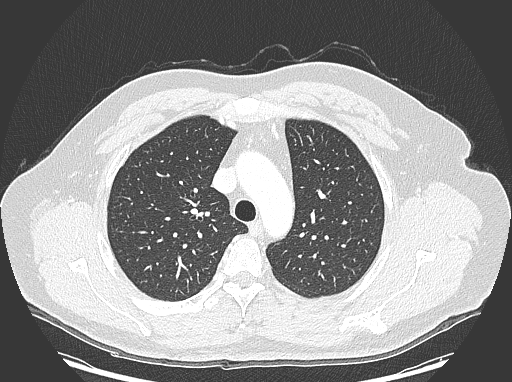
Thoracic CT, series of six axial images, cranial to caudal, lung window settings.
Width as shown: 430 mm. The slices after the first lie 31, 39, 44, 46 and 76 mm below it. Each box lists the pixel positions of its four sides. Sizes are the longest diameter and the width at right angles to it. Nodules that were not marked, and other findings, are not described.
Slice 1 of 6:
No marked nodule on this slice.
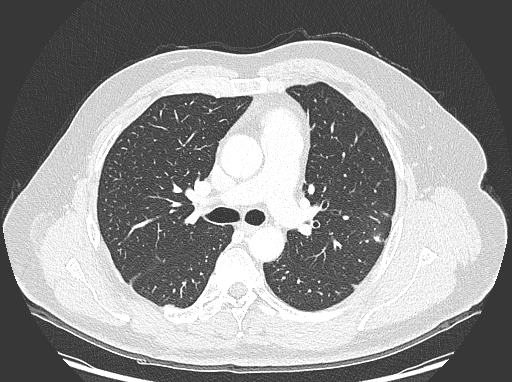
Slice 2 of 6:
There is a solid lung nodule in the left mid lung, measuring about 6 mm. It is larger on the slices below. Position: left=374, top=237, right=381, bottom=242.
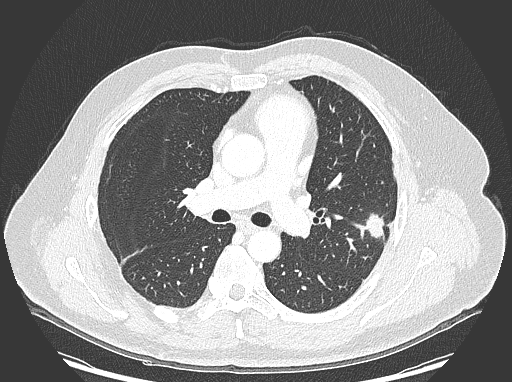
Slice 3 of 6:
The lung nodule measures about 22 by 16 mm here. It lies within left=366, top=213, right=384, bottom=237.
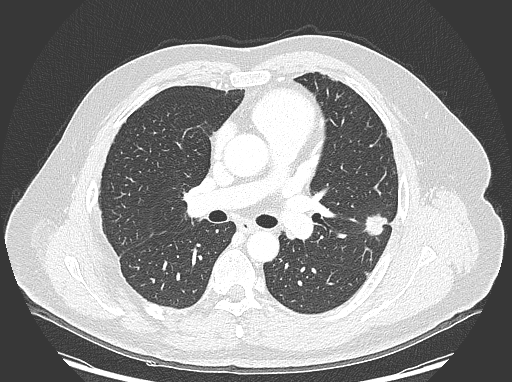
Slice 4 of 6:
The lung nodule measures about 20 by 18 mm here. Its bounding box is left=365, top=214, right=387, bottom=235.
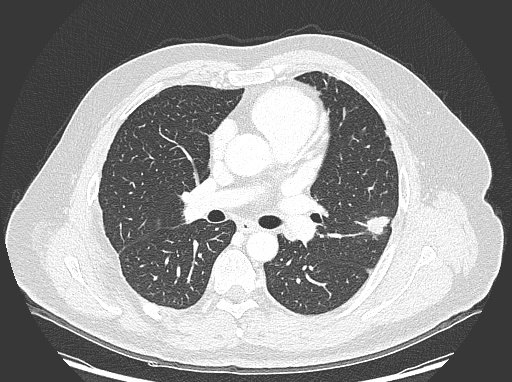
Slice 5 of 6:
The lung nodule measures about 21 by 14 mm here. It is dense throughout, with no ground-glass part. It lies within left=367, top=216, right=390, bottom=234.
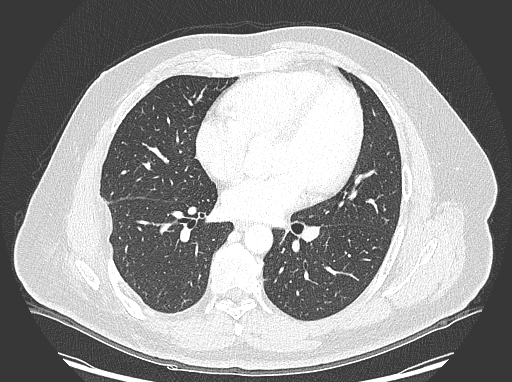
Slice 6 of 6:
No marked nodule on this slice.
IMPRESSION: Solid lung nodule in the left mid zone. It has a volume of about 3.7 mL and a craniocaudal extent of 22 mm.